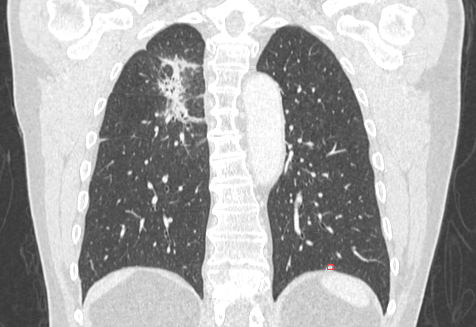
Thoracic CT, coronal reconstruction, lung window (level -600, width 1600 HU).
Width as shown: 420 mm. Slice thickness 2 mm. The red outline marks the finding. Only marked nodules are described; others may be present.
There is a pulmonary nodule in the left lower lobe, measuring about 0.4 x 0.4 cm.